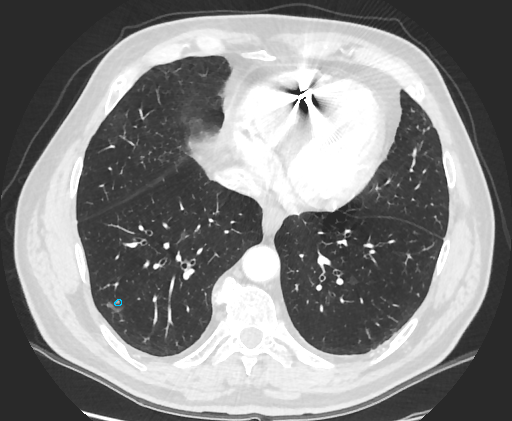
Chest CT with intravenous contrast, axial slice at the level of the lower lung zones, lung window (level -550, width 1400 HU).
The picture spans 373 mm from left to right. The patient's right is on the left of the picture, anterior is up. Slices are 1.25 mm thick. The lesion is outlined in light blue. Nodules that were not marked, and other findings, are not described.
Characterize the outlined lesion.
A nodule is seen in the right lower lung, posterior; it measures about 0.4 x 0.3 cm on this slice.